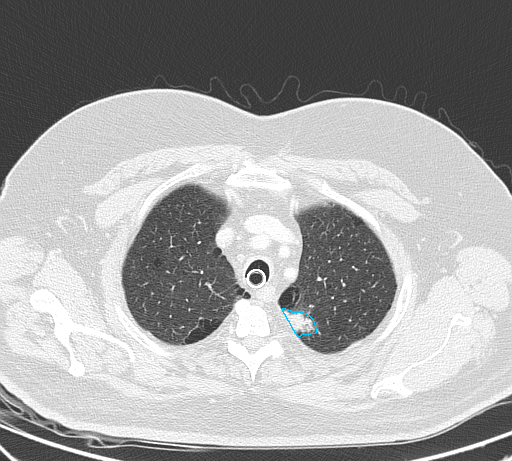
CT of the lungs, contrast-enhanced, transverse slice, lung window settings.
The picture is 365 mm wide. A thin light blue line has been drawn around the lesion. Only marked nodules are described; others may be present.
Solid nodule in the apical zone of the left lung, posteriorly, abutting the mediastinal or hilar structures, about 2.8 x 1.6 cm.